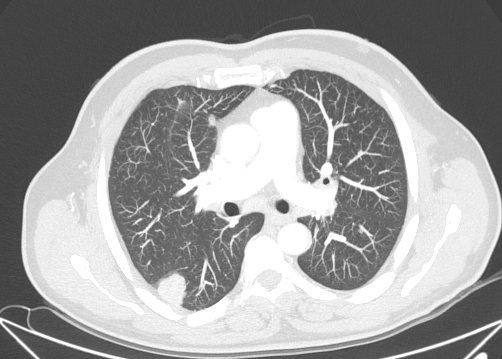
CT of the chest, 9 mm axial MIP, lung window (level -600, width 1600 HU).
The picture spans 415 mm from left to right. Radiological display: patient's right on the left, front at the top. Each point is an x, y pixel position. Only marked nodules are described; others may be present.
{"findings": "There are two pulmonary lesions on this projection. (1) Solid mass, 31 x 26 mm, in the right mid lung, posteriorly, at (172, 289). (2) 11 x 8 mm nodule in the right mid zone, anteriorly, at (212, 121).", "impression": "Multiple pulmonary lesions in the right lung, up to 31 mm here."}